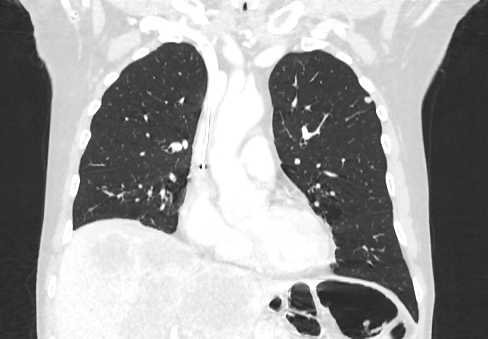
Chest CT, coronal reconstruction, lung window settings.
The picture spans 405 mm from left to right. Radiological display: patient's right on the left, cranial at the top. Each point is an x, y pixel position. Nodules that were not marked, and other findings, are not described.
Solid lung nodule in the left upper lobe, about 7 mm. It is of uniform soft-tissue density and hides the vessels within it. Position: (368, 99).